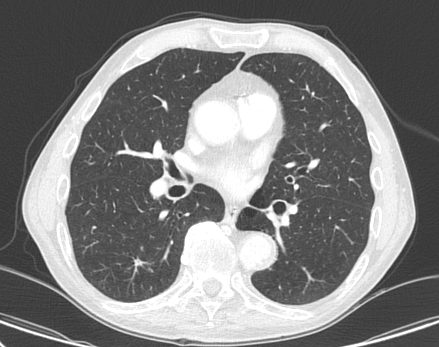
Chest CT, series of six axial images, cranial to caudal, lung window (level -600, width 1500 HU).
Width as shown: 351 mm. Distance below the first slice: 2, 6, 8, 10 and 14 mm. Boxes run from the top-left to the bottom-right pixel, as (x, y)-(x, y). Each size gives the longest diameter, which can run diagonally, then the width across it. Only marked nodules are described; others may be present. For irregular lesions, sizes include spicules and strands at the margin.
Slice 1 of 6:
Irregular nodule or cluster of touching nodules in the mid zone of the right lung, posterior, about 1.2 x 0.9 cm. It lies within (133, 258)-(147, 268).
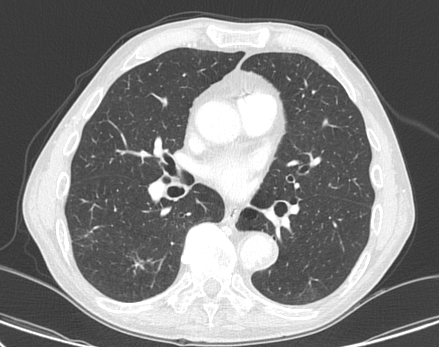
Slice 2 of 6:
A cluster of touching nodules or irregular nodule is seen in the right mid zone, posteriorly; it measures about 0.9 x 0.7 cm on this slice. Position: (133, 261)-(143, 270).
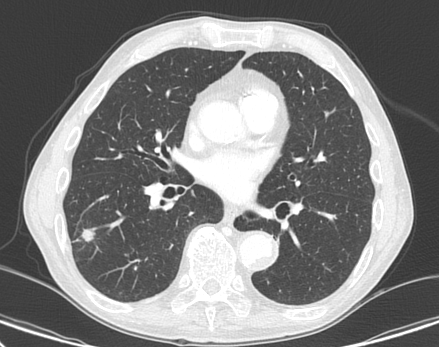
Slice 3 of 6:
There is a solid nodule in the right lung, posteriorly, measuring about 1.2 x 1.1 cm. This slice passes near its upper edge. Position: (82, 229)-(96, 242).
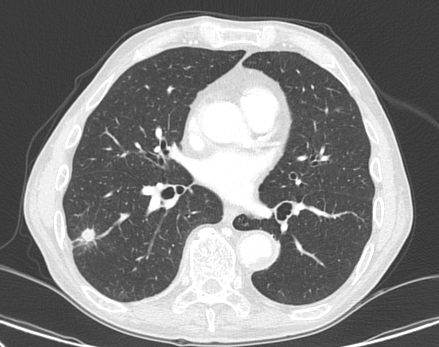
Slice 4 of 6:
An irregular nodule or cluster of touching nodules is seen in the right lung, posterior; it measures about 2.1 x 1.4 cm on this slice. Location on the image: (72, 229)-(96, 245).
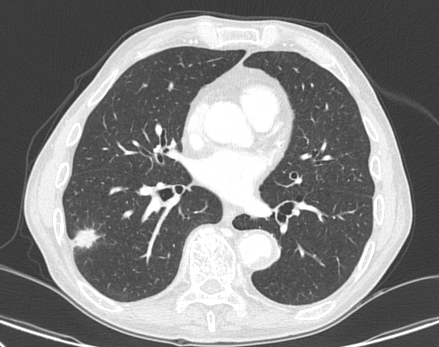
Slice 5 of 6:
This slice shows a solid nodule of about 2.6 x 1.5 cm in the right lung, posterior. Location on the image: (70, 229)-(101, 248).
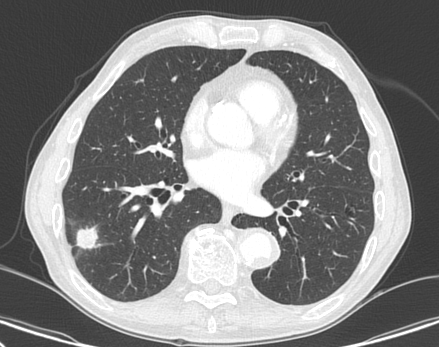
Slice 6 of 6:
There is an irregular nodule or cluster of touching nodules in the right lung, posterior, measuring about 2.5 x 2.2 cm. It is of uniform soft-tissue density and hides the vessels within it. It lies within (76, 224)-(101, 249).
Summary: These slices show multiple nodules in the right lung.